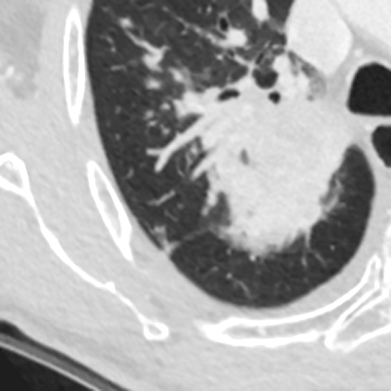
CT of the lungs, targeted axial slice, lung window (level -450, width 1500 HU).
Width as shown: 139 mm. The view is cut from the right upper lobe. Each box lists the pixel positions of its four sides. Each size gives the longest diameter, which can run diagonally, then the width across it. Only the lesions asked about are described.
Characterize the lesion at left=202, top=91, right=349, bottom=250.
Solid lung mass in the right upper lobe, abutting the mediastinal or hilar structures, about 5.9 x 5.3 cm.